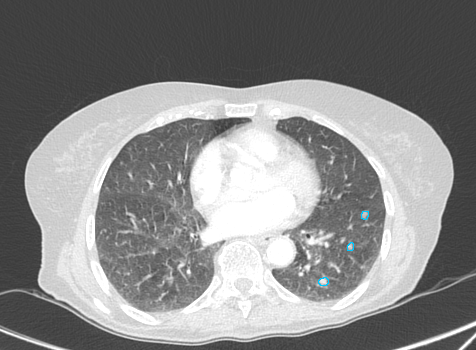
Chest CT, contrast-enhanced, axial image, lung window settings.
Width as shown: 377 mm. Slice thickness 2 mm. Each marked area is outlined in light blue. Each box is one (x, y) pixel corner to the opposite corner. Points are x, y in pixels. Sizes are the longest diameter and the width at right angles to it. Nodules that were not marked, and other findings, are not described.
This slice shows three pulmonary nodules. (1) 7 by 5 mm solid nodule in the left lower lobe, posterior, within (319, 278) to (327, 284). (2) 6 by 4 mm nodule in the left lower lobe, surrounded by aerated lung, at (350, 247). (3) Nodule, 6 mm, in the left lower zone, at (365, 214).